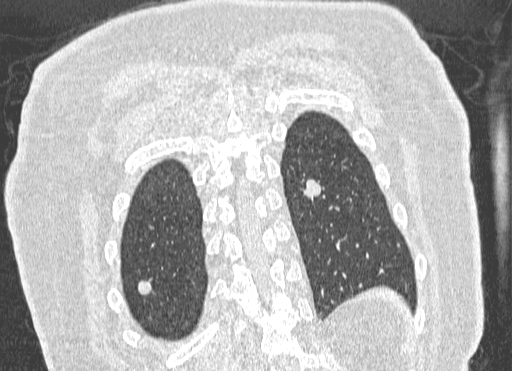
Chest CT, coronal reformatted image, lung window (level -600, width 1600 HU).
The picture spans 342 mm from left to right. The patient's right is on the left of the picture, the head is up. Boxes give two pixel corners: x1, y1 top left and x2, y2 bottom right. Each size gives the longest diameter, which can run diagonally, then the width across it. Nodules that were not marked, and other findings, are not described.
{"findings": "Two nodules are seen on this plane. (1) Solid lung nodule, 1.2 x 1.1 cm, in the right lower lobe, within x1=138 y1=280 x2=152 y2=295. (2) Solid lung nodule, 1.4 x 1.3 cm, in the left lung, within x1=303 y1=180 x2=321 y2=198.", "impression": "Two pulmonary nodules, one in each lung, the largest 1.4 cm on this plane."}